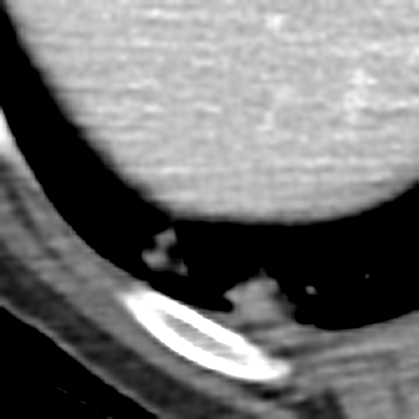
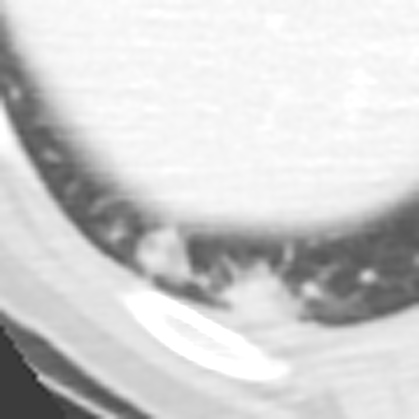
CT of the lungs, targeted transverse slice, mediastinal window, then lung window.
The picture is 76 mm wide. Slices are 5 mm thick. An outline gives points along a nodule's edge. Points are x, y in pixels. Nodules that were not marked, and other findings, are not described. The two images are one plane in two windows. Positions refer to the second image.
There are two pulmonary nodules on this slice. (1) Solid nodule, 1.2 x 0.8 cm, against the costal pleura, outline (151, 233) (140, 244) (141, 264) (150, 273) (192, 287) (179, 242) (169, 233). (2) 1.7 x 0.9 cm solid nodule, abutting the pleura, outline (217, 299) (231, 311) (263, 320) (295, 320) (305, 309) (296, 294) (266, 270) (238, 276).